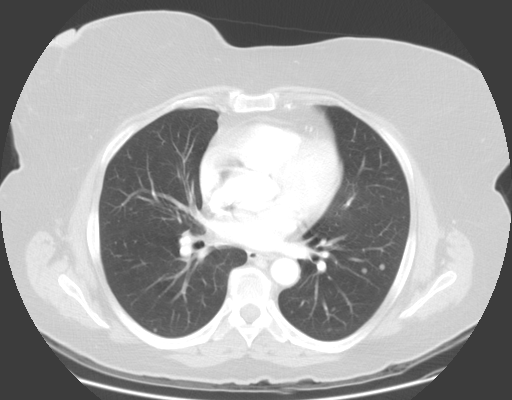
Thoracic CT, contrast-enhanced, six axial slices from top to bottom, lung window.
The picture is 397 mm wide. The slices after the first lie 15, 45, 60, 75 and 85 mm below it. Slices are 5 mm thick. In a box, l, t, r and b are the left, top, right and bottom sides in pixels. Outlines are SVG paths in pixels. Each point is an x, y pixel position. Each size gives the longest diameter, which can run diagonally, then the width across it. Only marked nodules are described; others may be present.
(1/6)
Five nodules are seen on this slice. (1) 4 mm pulmonary nodule in the mid zone of the right lung, posteriorly, abutting the pleura, at (155, 329). (2) Pulmonary nodule, 4 mm, in the left mid zone, posterior, peripheral, at (329, 331). (3) Pulmonary nodule, 4 mm, in the left mid zone, posterior, away from the chest wall, at (333, 309). (4) Pulmonary nodule, 5 mm, in the left mid zone, away from the chest wall, at (364, 270). (5) 7 x 5 mm pulmonary nodule in the left mid lung, peripheral, at (382, 266).
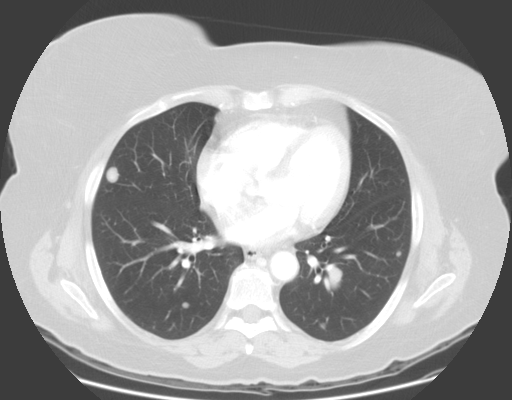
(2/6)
There are five pulmonary nodules on this slice. (1) 14 x 11 mm solid pulmonary nodule in the right lung, within l=106, t=166, r=119, b=183. (2) Pulmonary nodule, 6 mm, in the right lung, posteriorly, away from the chest wall, within l=182, t=303, r=189, b=308. (3) Pulmonary nodule, 5 mm, in the left lung, posterior, close to the pleura, within l=320, t=322, r=326, b=328. (4) Solid pulmonary nodule, 18 x 12 mm, in the left lung, posteriorly, outline M331 267L328 270V275L331 280V284L333 288L335 289L340 282V277L342 275V272L336 267Z. (5) 5 mm pulmonary nodule in the left lung, close to the pleura, within l=395, t=251, r=401, b=256.
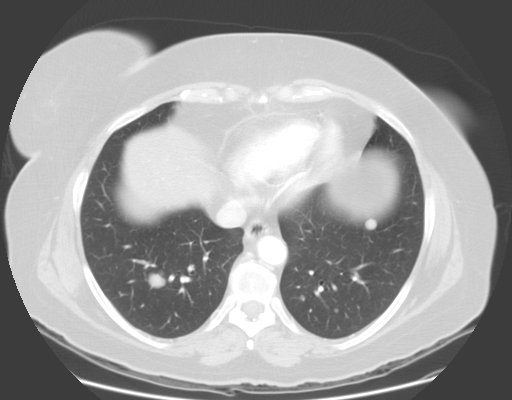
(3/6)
There are two pulmonary nodules on this slice. (1) 15 x 12 mm solid pulmonary nodule in the right lower lobe, posterior, outline M151 273L148 278L149 284L153 288L162 287L165 284V280L158 274Z. (2) Pulmonary nodule, 10 x 10 mm, in the left lower zone, within l=365, t=218, r=377, b=230.
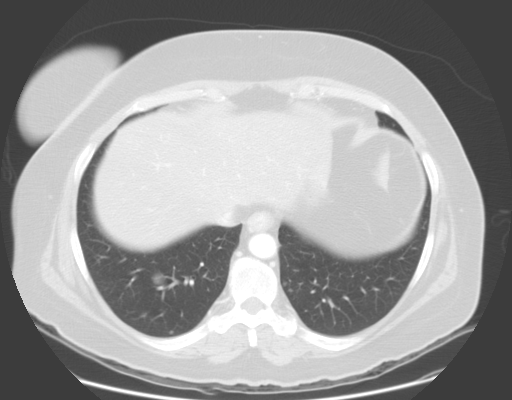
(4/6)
There are two pulmonary nodules on this slice. (1) Solid pulmonary nodule, 9 x 7 mm, in the right lower lobe, posterior, within l=154, t=273, r=162, b=284. (2) 4 mm pulmonary nodule in the lower zone of the right lung, posterior, at (171, 332).
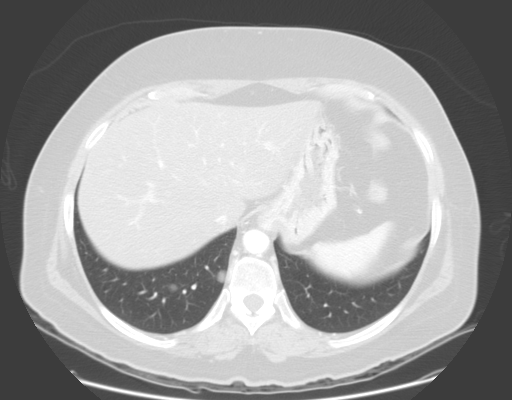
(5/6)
There are two pulmonary nodules on this slice. (1) Pulmonary nodule, 7 mm, in the right lower lung, within l=170, t=284, r=177, b=291. (2) 11 x 7 mm pulmonary nodule in the lower zone of the right lung, within l=217, t=269, r=225, b=283.
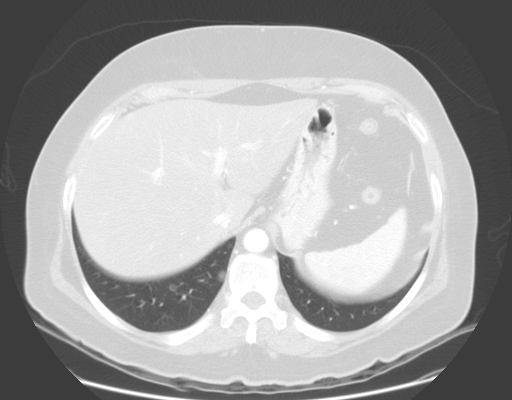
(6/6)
A pulmonary nodule is seen in the right lower lung; it measures about 8 x 5 mm on this slice. It lies within l=219, t=270, r=225, b=280.
Conclusion: These slices show multiple nodules in both lungs.